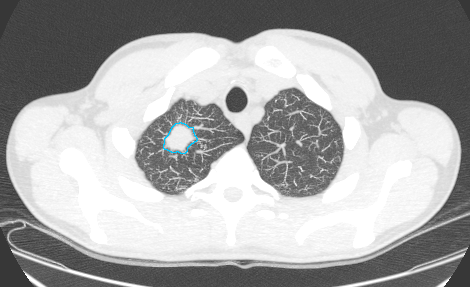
CT of the chest, axial maximum intensity projection, 9 mm slab, lung window (level -600, width 1500 HU).
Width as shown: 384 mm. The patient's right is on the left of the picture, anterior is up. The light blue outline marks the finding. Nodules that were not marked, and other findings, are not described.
On this image: A solid pulmonary nodule is seen in the right lung; it measures about 28 by 23 mm on this projection.
IMPRESSION: 28 mm solid pulmonary nodule in the right lung.